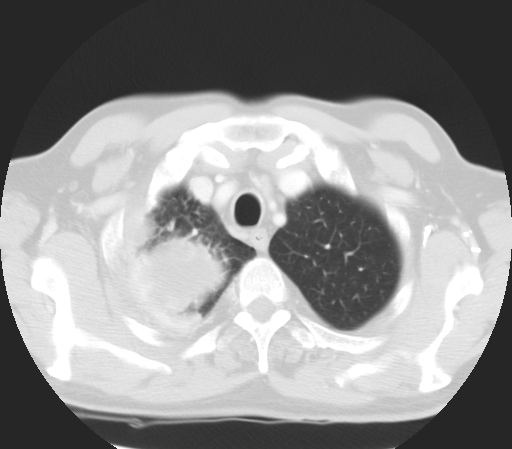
Thoracic CT, contrast-enhanced, series of five axial images, cranial to caudal, lung window settings.
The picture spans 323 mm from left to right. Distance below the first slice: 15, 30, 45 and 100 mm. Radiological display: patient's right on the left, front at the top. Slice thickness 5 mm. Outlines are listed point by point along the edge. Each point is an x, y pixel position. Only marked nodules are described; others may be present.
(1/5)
Solid mass in the right upper zone, about 77 by 63 mm. Its outline runs through 147,214 132,242 131,293 167,323 188,328 200,320 198,309 223,286 226,265 213,246 181,234 174,227 173,218 161,225.
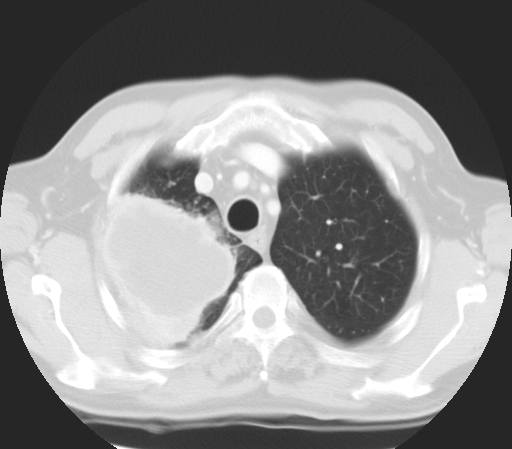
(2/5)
At this level it is about 105 by 81 mm. It is of uniform soft-tissue density and hides the vessels within it. Its edge follows 121,192 107,209 101,247 118,289 124,318 145,345 172,348 192,342 202,331 201,314 224,295 233,279 234,255 215,213 194,211 160,196.
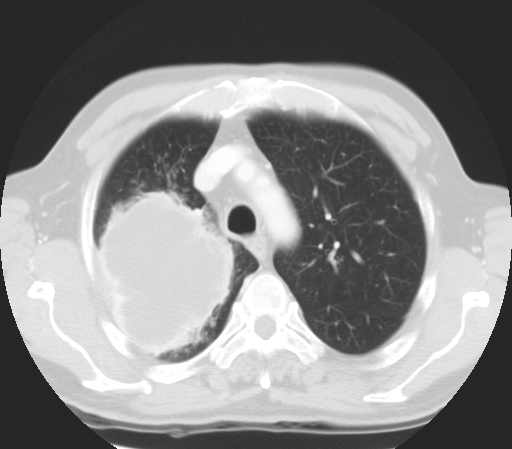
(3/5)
The mass measures about 104 by 88 mm here. It is largest on this slice. Its edge follows 138,193 108,208 95,248 95,268 106,310 114,323 137,345 165,354 204,340 234,281 234,258 225,239 200,209 169,191.
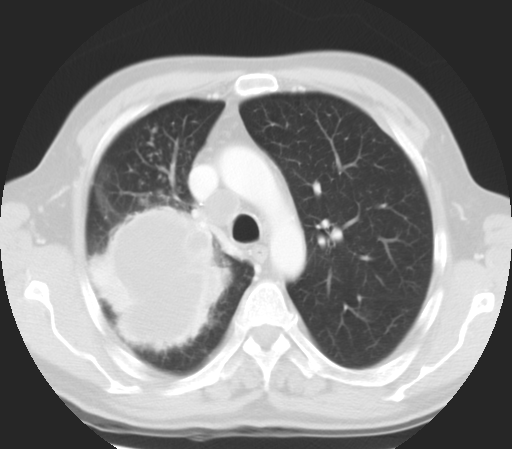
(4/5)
It measures about 93 by 90 mm on this slice. Its edge follows 161,205 131,213 113,227 103,248 90,261 89,271 98,295 128,341 142,349 171,351 191,343 204,331 231,281 231,269 203,225 183,211.
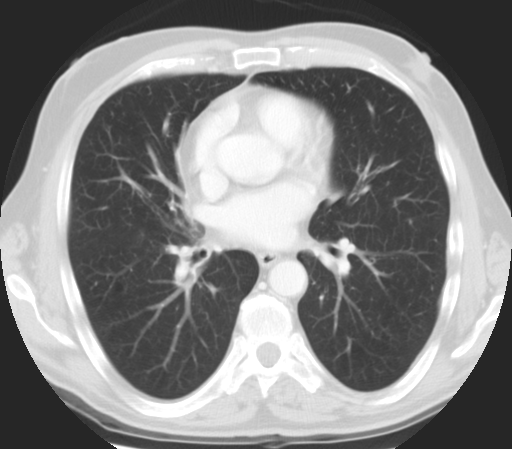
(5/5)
No marked nodule on this slice.
Summary: Solid mass in the right upper zone, up to 105 mm on these images.